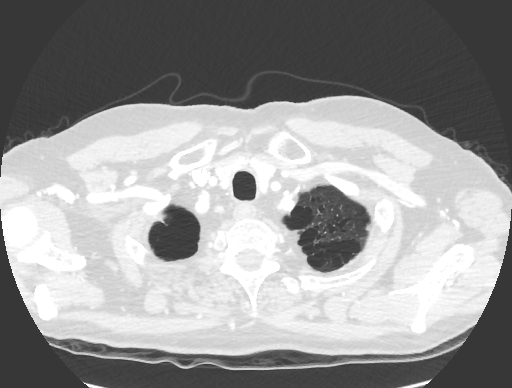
Chest CT, seven axial slices from top to bottom, lung window.
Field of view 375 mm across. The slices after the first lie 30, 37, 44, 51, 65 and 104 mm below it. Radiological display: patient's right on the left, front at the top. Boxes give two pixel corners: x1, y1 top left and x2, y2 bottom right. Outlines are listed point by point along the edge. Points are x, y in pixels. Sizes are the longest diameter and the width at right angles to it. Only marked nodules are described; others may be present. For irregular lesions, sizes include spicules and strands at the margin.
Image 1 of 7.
No nodule is recorded at this level.
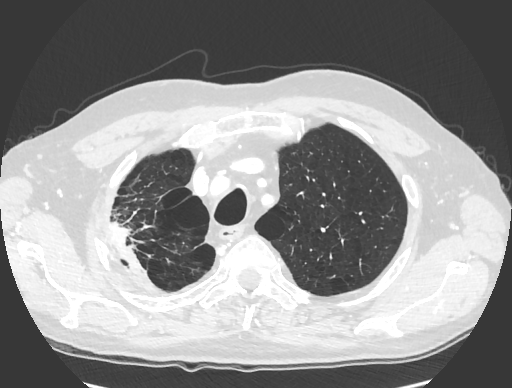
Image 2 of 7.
There is an elongated opacity in the right upper lobe, measuring about 63 x 20 mm. It is larger on the slices below. Its edge follows 112,221 110,223 112,238 119,255 127,263 129,272 143,284 162,291 148,278 134,251 136,246 133,243 126,244 131,229.
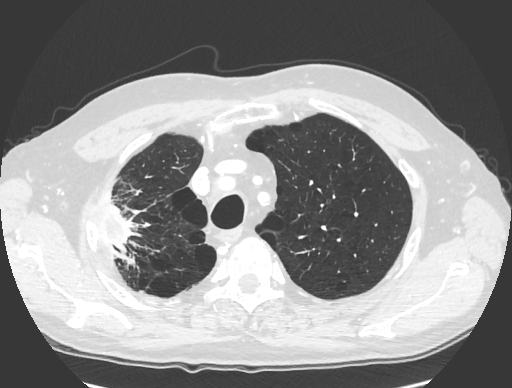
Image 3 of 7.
The mass measures about 53 x 26 mm here. Position: x1=107 y1=198 x2=141 y2=266.
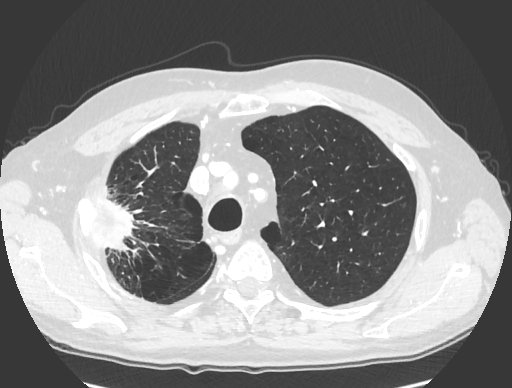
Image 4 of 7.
The mass measures about 51 x 29 mm here. Position: x1=98 y1=185 x2=134 y2=252.
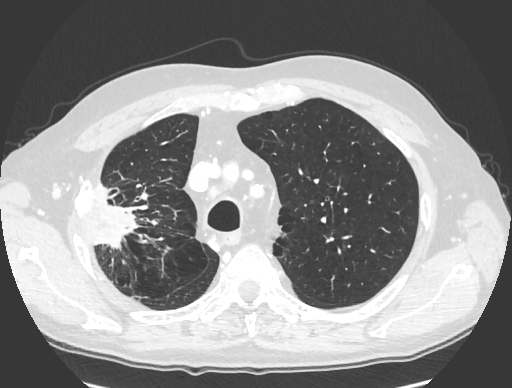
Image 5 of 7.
It measures about 53 x 38 mm on this slice. Position: x1=93 y1=183 x2=138 y2=251.
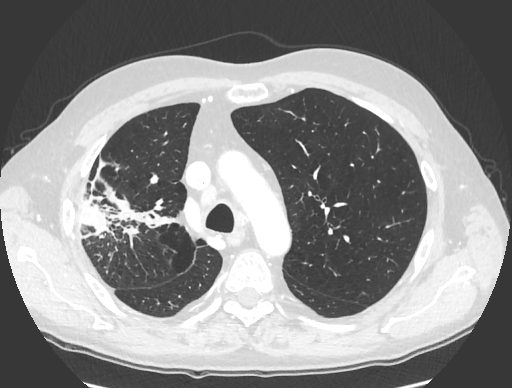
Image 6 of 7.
It measures about 60 x 45 mm on this slice. Its bounding box is x1=82 y1=159 x2=144 y2=238.
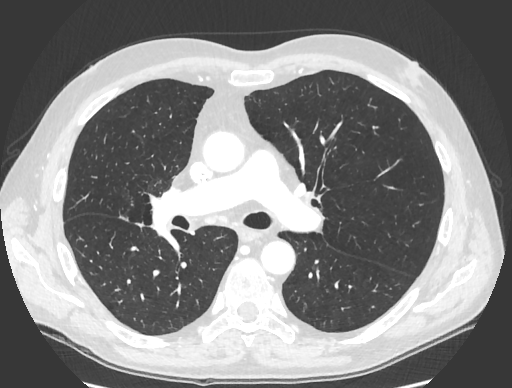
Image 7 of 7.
No marked nodule on this slice.
IMPRESSION: Solid mass in the right upper lobe, up to 63 mm on these images.